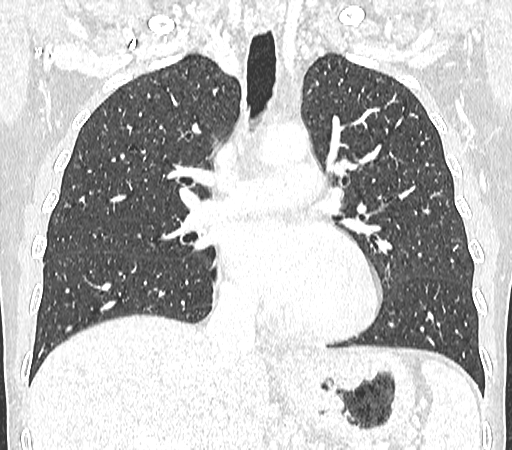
Chest CT with intravenous contrast, coronal reformat, lung window settings.
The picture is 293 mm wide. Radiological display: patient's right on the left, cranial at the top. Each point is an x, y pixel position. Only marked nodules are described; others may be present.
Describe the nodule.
This plane shows a lung nodule of about 0.4 x 0.3 cm in the right lung.
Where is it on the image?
Position: (123, 155).